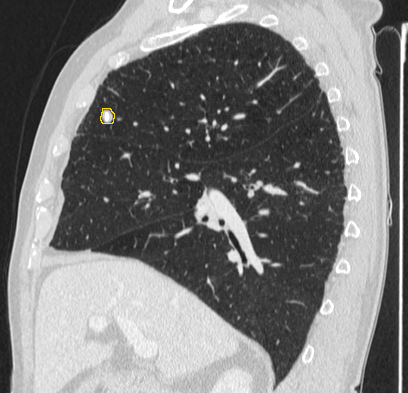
Chest CT, contrast-enhanced, sagittal reformatted image, lung window settings.
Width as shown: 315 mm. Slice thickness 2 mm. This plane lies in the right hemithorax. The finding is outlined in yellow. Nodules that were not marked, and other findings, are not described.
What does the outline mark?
There is a pulmonary nodule in the right upper lobe, anteriorly, measuring about 12 x 10 mm.